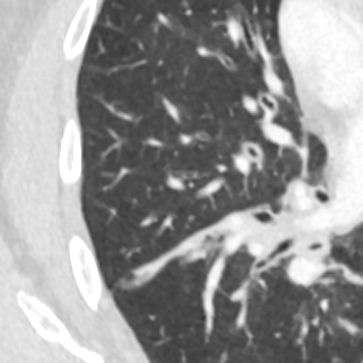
Chest CT, eight magnified axial slices from top to bottom, lung window settings.
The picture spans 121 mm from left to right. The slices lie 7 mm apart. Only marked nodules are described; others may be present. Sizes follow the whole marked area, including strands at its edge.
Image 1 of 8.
An elongated opacity is seen in the lung; it measures about 31 by 6 mm on this slice.
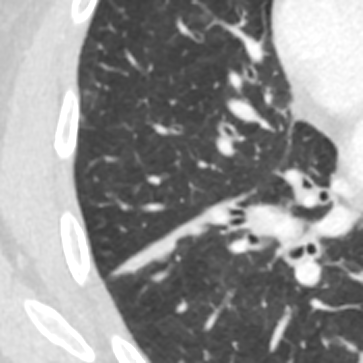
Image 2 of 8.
Elongated, band-like lesion in the lung, about 44 by 7 mm.
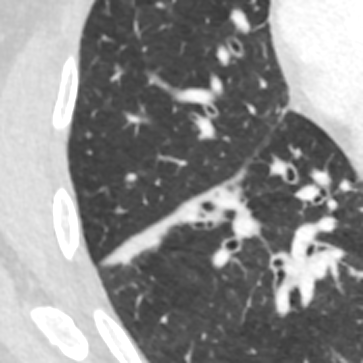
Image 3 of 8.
Band-like opacity in the lung, about 38 by 8 mm.
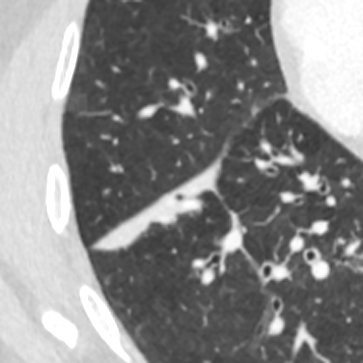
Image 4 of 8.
Elongated, band-like lesion in the lung, about 48 by 9 mm. It is of uniform soft-tissue density and hides the vessels within it.
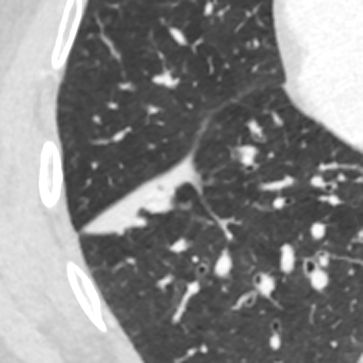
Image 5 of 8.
Elongated, band-like lesion in the lung, about 41 by 11 mm.
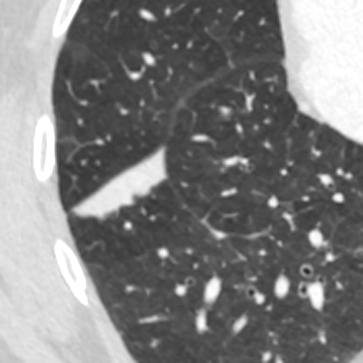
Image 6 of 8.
There is a band-like opacity in the lung, measuring about 34 by 9 mm.
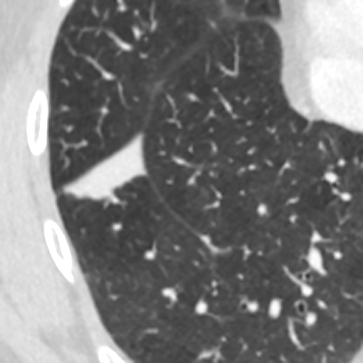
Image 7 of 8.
This slice shows a solid lesion of about 29 by 11 mm in the lung.
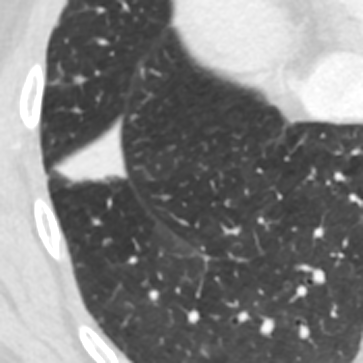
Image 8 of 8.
This slice shows a solid lesion of about 24 by 15 mm in the lung.
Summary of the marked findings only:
Solid lesion in the lung, up to 48 mm on these images.